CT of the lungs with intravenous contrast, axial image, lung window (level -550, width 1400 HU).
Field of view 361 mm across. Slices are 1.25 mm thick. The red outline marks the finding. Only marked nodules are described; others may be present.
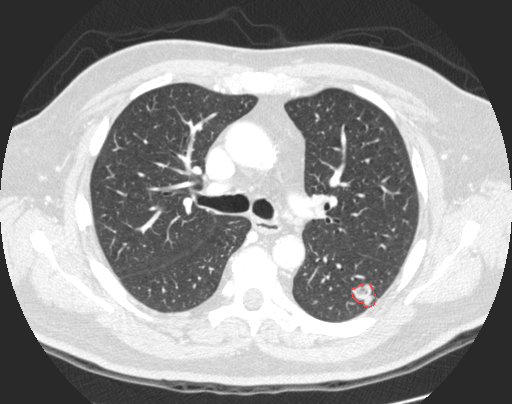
On this image: This slice shows a solid pulmonary nodule of about 1.8 x 1.4 cm in the left lung, posteriorly, against the costal pleura.
Summary: Left lung: solid pulmonary nodule, 1.8 cm.